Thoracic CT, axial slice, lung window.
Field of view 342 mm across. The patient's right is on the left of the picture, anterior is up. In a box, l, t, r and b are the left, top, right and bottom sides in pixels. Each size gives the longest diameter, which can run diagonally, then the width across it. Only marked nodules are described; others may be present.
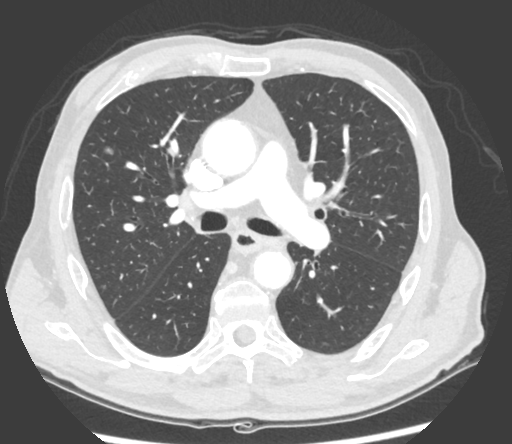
On this image: This slice shows a solid pulmonary nodule of about 7 x 5 mm in the mid zone of the right lung, anterior. It is larger on the slices below. Position: l=104, t=147, r=113, b=155.